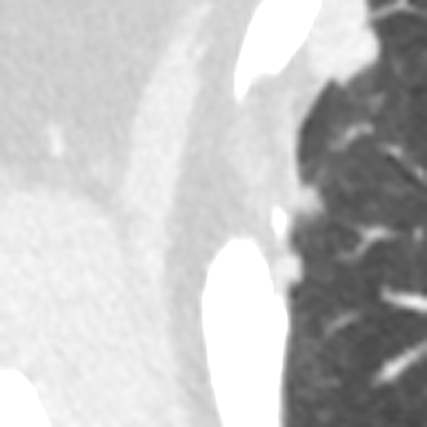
Thoracic CT, axial slice, magnified, lung window (level -550, width 1400 HU).
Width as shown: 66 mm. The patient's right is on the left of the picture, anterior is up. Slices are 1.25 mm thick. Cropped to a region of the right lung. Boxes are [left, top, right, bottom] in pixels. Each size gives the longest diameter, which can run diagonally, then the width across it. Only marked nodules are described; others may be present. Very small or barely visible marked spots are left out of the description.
- Findings: Pulmonary nodule in the right lung, about 4 mm.
- Position: [289, 251, 306, 279].